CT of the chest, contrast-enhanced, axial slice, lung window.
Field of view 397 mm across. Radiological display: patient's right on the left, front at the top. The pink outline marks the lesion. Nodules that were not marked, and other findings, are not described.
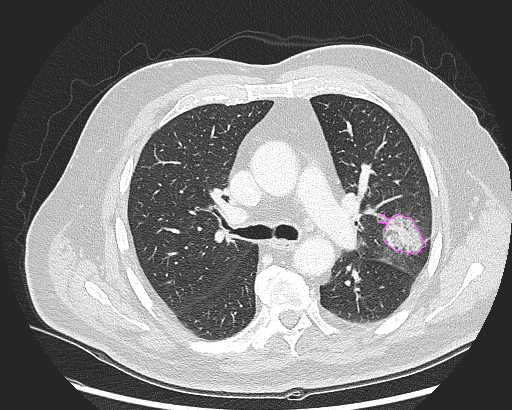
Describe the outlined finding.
Solid mass in the left mid lung, about 43 x 26 mm.